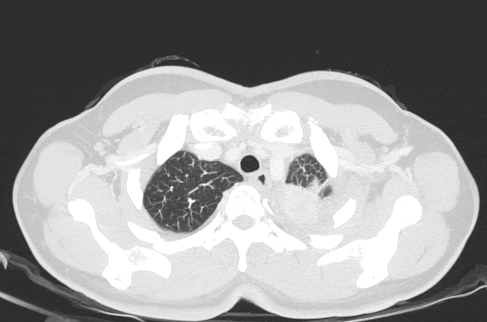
CT of the lungs with intravenous contrast, axial maximum intensity projection, 10 mm slab, lung window settings.
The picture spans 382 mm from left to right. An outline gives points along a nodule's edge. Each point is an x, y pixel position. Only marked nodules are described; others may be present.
- Findings: There is a solid lung mass in the left upper lobe, measuring about 5.3 x 4.7 cm.
- Position: Its outline runs through 333,176 321,198 317,196 321,188 315,184 306,189 283,183 281,190 274,194 280,212 285,214 291,224 317,234 328,231 340,203 339,192.
- Impression: Left upper lobe: solid lung mass, 5.3 cm.